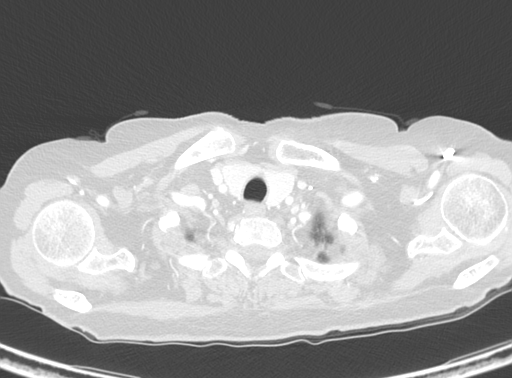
CT of the chest, series of six axial images, cranial to caudal, lung window settings.
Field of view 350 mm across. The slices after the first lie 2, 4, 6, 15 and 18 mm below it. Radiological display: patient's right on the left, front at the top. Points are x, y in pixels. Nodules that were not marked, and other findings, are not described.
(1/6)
A lung nodule is seen in the apical zone of the left lung, posterior, in contact with the chest wall pleura; it measures about 1.1 x 1.0 cm on this slice. Position: (333, 251).
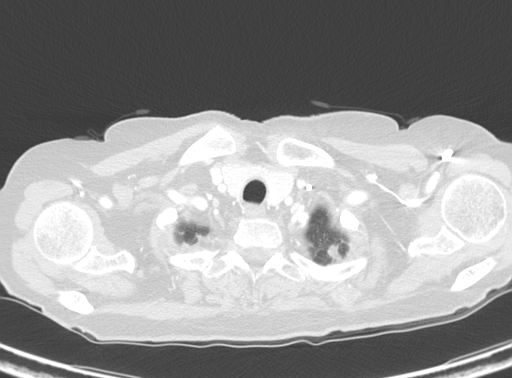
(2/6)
Lung nodule in the apical zone of the left lung, posteriorly, abutting the pleura, about 1.3 x 1.0 cm. Position: (333, 252).
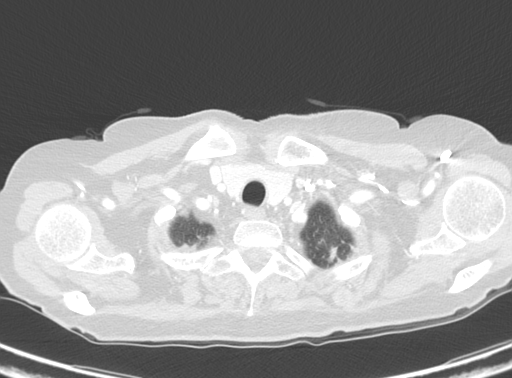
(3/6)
There is a lung nodule in the left apical zone, posteriorly, in contact with the chest wall pleura, measuring about 1.4 x 0.7 cm. It lies at (333, 252).
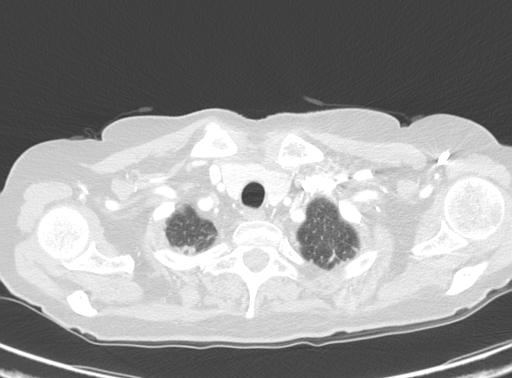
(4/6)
A cluster of touching nodules or irregular nodule is seen in the left apical lung, posterior; it measures about 1.0 x 0.7 cm on this slice. It lies at (334, 256).
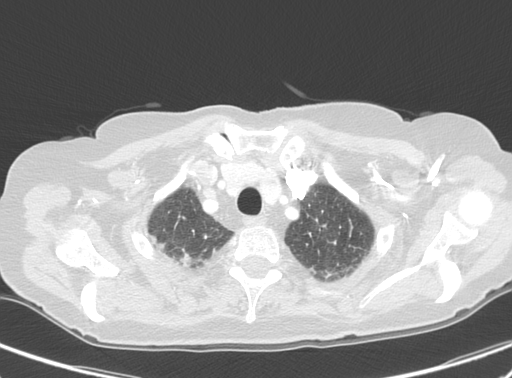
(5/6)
At least two nodules are seen on this slice. (1) 1.4 x 0.7 cm irregular nodule or cluster of touching nodules in the right apical zone, against the costal pleura, at (153, 238). (2) 1.0 x 0.9 cm lung nodule in the right apical zone, posterior, at (186, 261).
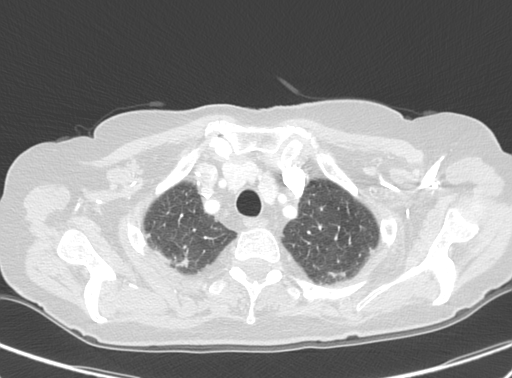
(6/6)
This slice shows three pulmonary nodules. (1) Lung nodule, 0.4 x 0.4 cm, in the apical zone of the right lung, at (148, 236). (2) Lung nodule, 0.9 x 0.7 cm, in the apical zone of the right lung, posteriorly, at (184, 264). (3) Lung nodule, 1.2 x 0.5 cm, in the apical zone of the left lung, posteriorly, abutting the pleura, at (342, 274).
IMPRESSION: Multiple pulmonary nodules in both lungs.